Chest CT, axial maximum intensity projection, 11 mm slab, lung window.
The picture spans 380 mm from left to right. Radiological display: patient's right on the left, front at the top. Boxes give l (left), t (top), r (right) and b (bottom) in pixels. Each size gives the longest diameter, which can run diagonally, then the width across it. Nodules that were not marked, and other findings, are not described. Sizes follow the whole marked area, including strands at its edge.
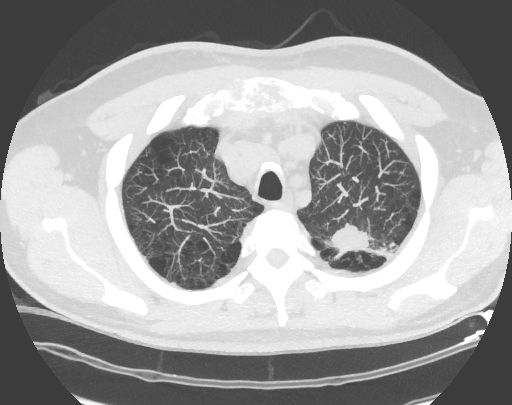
- Findings: There is a lobulated or irregular solid mass in the left lung, posterior, measuring about 4.3 x 2.5 cm.
- Position: Its bounding box is l=330, t=224, r=386, b=256.
- Impression: Left lung: solid mass, 4.3 cm.